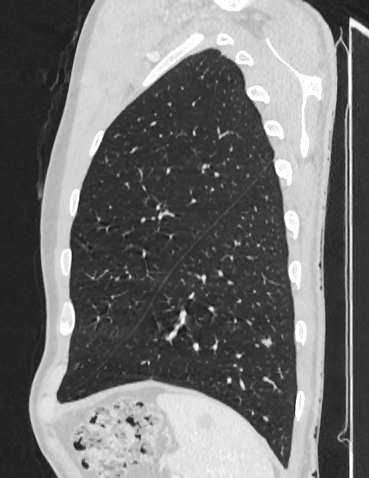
Thoracic CT, sagittal reconstruction, lung window settings.
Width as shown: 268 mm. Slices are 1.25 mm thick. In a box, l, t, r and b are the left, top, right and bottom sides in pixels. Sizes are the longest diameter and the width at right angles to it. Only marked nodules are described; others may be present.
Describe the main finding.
There is a nodule in the lower lobe, posteriorly, measuring about 9 mm.
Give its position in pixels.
Location on the image: l=262, t=337, r=272, b=346.